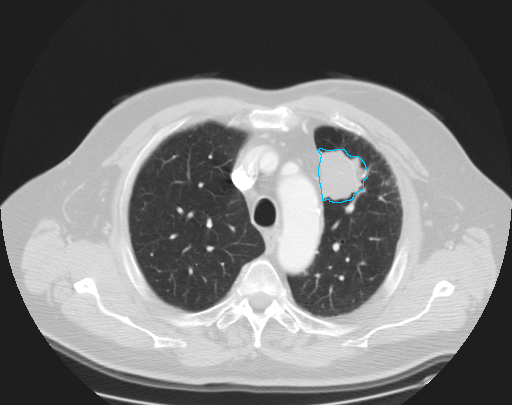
CT of the chest with intravenous contrast, transverse slice, lung window settings.
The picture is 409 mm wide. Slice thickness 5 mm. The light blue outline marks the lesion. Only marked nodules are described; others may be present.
A solid mass is seen in the left lung, anteriorly; it measures about 4.7 x 4.3 cm on this slice.